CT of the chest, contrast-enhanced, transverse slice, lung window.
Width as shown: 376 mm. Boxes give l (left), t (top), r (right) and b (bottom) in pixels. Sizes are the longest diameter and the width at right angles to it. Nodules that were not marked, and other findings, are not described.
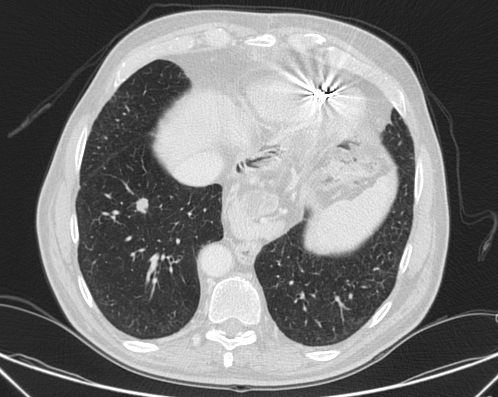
This slice shows a solid nodule of about 12 x 11 mm in the lower zone of the right lung. Position: l=136, t=198, r=148, b=213.